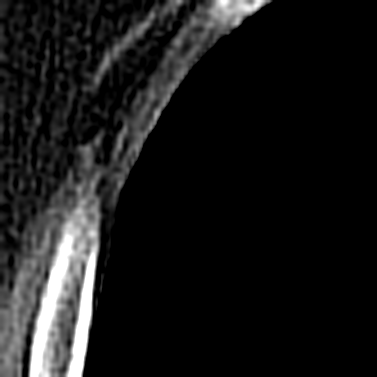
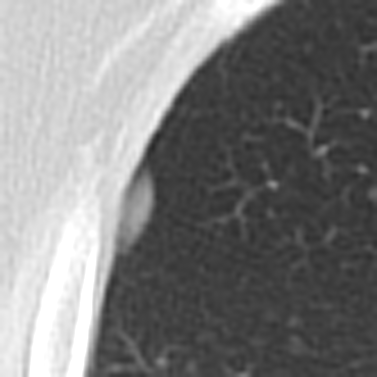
Thoracic CT, enlarged axial image, mediastinal window, then lung window.
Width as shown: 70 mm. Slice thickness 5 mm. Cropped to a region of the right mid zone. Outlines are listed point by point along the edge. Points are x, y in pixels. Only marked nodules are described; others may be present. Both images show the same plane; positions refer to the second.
Findings: Elongated, band-like lesion in the right mid lung, abutting the pleura, about 16 by 5 mm. Its outline runs through 139,165 120,247 134,239 153,215 149,176.
Summary: Elongated opacity in the mid zone of the right lung, 16 mm.